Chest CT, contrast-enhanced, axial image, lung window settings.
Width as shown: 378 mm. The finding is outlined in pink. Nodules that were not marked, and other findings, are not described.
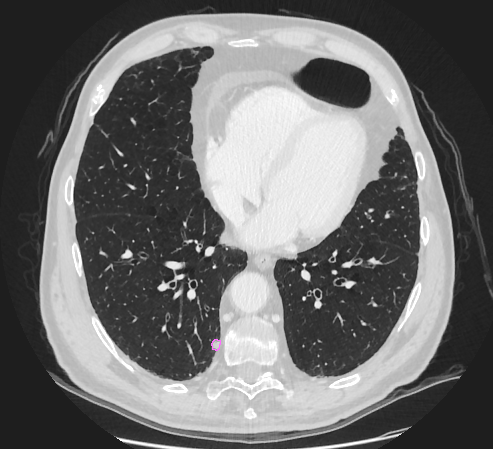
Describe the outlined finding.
There is a pulmonary nodule in the lower zone of the right lung, posterior, measuring about 7 mm.